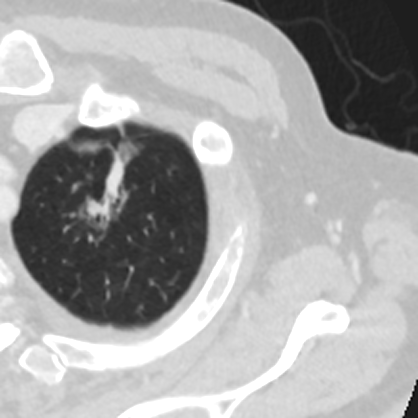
CT of the lungs, series of eight enlarged axial images, cranial to caudal, lung window (level -450, width 1500 HU).
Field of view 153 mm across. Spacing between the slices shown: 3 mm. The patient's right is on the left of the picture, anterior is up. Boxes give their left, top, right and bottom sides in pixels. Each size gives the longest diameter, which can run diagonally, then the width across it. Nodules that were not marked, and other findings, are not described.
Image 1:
This slice shows a solid nodule of about 17 x 6 mm in the lung. It is larger on the slices below. Position: left=107, top=157, right=125, bottom=202.
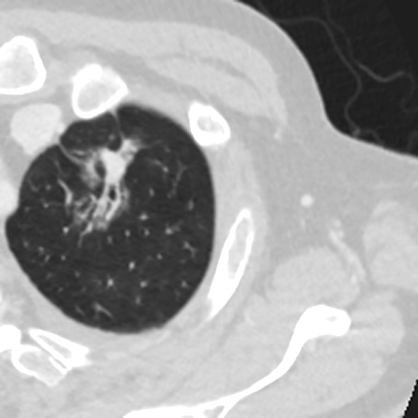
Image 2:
There is a solid nodule in the lung, measuring about 14 x 9 mm. It is larger on the slices below. Its bounding box is left=102, top=148, right=126, bottom=185.
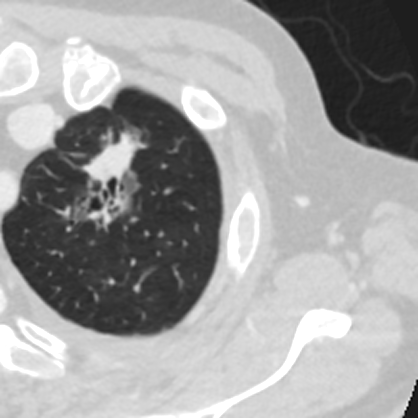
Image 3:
This slice shows a solid nodule of about 21 x 13 mm in the lung. It is larger on the slices below. Location on the image: left=85, top=136, right=135, bottom=183.
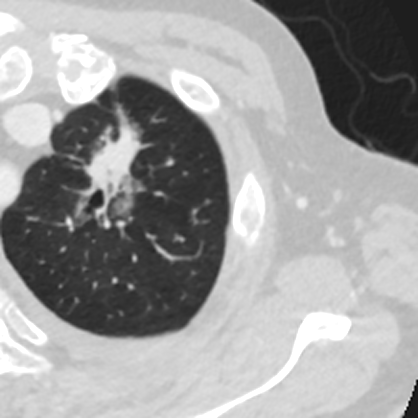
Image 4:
This slice shows a solid nodule of about 25 x 14 mm in the lung. Location on the image: left=90, top=128, right=137, bottom=191.
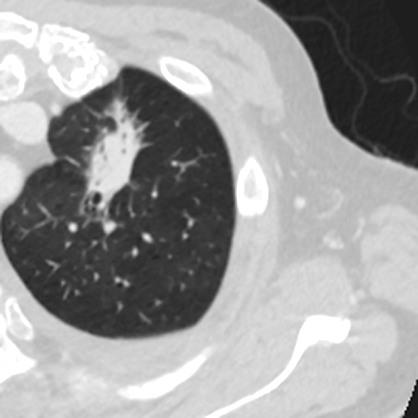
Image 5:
This slice shows a solid mass of about 31 x 15 mm in the lung, subpleural. It is dense throughout, with no ground-glass part. Its bounding box is left=90, top=123, right=139, bottom=204.
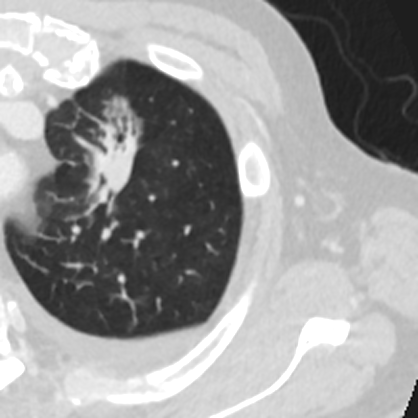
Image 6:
A solid nodule is seen in the lung; it measures about 28 x 13 mm on this slice. It lies within left=98, top=117, right=137, bottom=191.
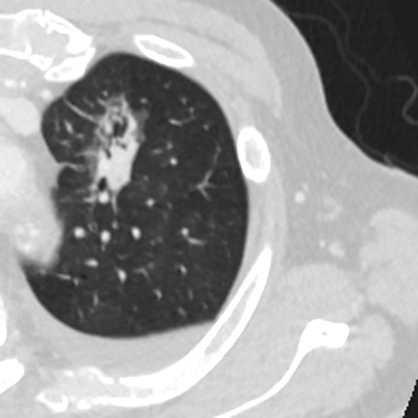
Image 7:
Solid nodule in the lung, about 22 x 14 mm. Position: left=98, top=136, right=141, bottom=193.
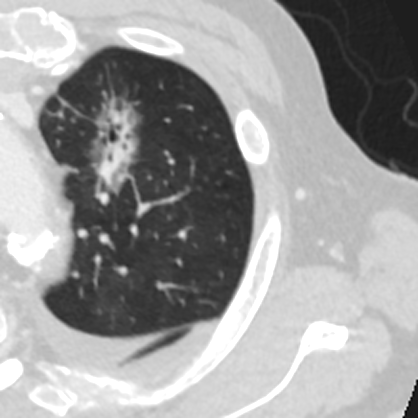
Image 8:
Solid nodule in the lung, about 16 x 9 mm. It is larger on the slices above. Location on the image: left=102, top=148, right=133, bottom=185.
Impression: Solid mass in the lung, up to 31 mm on these images.